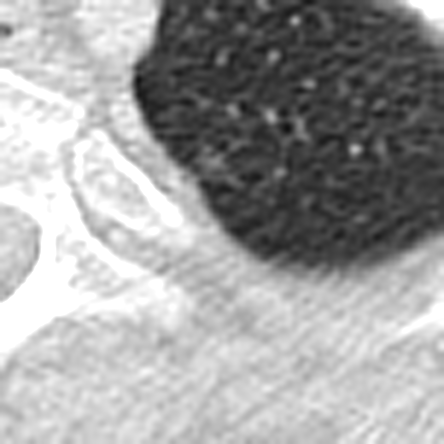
Thoracic CT, enlarged axial image, lung window settings.
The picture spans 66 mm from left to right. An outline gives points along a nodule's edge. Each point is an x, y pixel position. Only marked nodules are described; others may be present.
{"findings": "Nodule in the lung, about 0.5 x 0.4 cm.", "position": "Its outline runs through 206,153 200,167 214,180 225,179 226,154."}